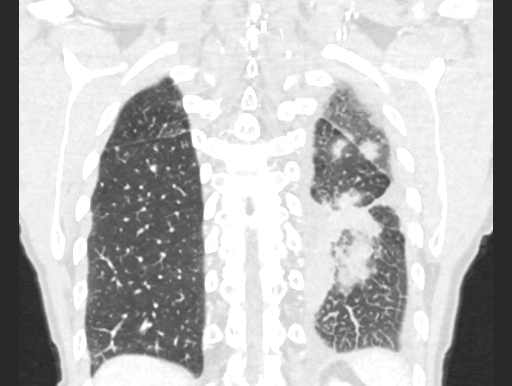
Thoracic CT, contrast-enhanced, coronal reconstruction, lung window (level -550, width 1400 HU).
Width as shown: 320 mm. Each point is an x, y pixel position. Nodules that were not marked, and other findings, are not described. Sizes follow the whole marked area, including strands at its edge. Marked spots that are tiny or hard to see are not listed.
This plane shows at least four lesions. (1) 4 mm lung nodule in the right upper zone, at (178, 103). (2) 15 x 8 mm irregular nodule or cluster of touching nodules in the left lung, at (338, 146). (3) Group of merging nodules or irregular mass, 86 x 51 mm, in the left lung, at (326, 259). (4) 13 x 12 mm lesion in the left lung, at (370, 150).